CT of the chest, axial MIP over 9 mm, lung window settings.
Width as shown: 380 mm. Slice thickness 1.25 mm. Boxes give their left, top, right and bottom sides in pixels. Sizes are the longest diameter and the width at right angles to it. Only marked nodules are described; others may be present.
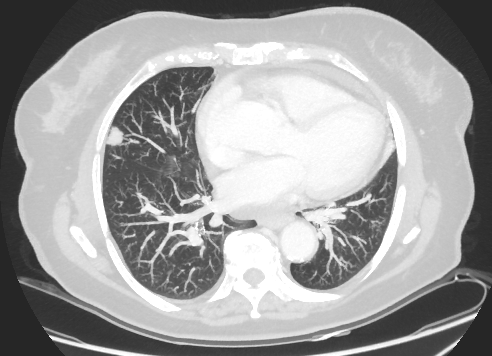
Description: A solid nodule is seen in the right lung; it measures about 17 x 14 mm on this projection. Its bounding box is left=106, top=126, right=123, bottom=146.
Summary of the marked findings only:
Solid nodule in the right lung, 17 mm.